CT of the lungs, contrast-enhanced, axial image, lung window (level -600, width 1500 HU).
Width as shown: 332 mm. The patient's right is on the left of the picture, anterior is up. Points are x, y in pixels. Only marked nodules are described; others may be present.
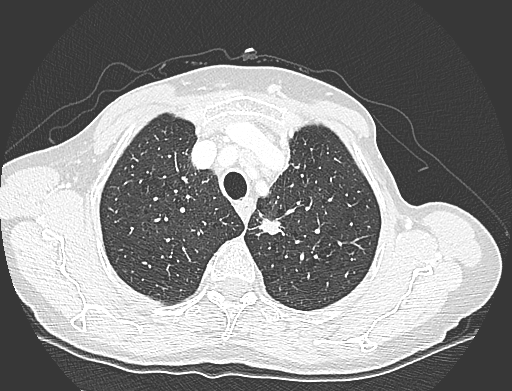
- Findings: Solid lung nodule in the left upper zone, about 14 x 12 mm.
- Position: It lies at (272, 227).